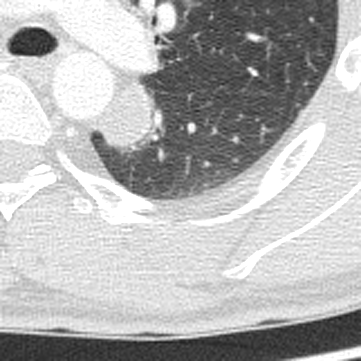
Chest CT, magnified axial slice, lung window settings.
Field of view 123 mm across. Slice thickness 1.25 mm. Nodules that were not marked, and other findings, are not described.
Solid nodule in the lung, abutting the mediastinal or hilar structures, about 25 x 16 mm. It is dense throughout, with no ground-glass part.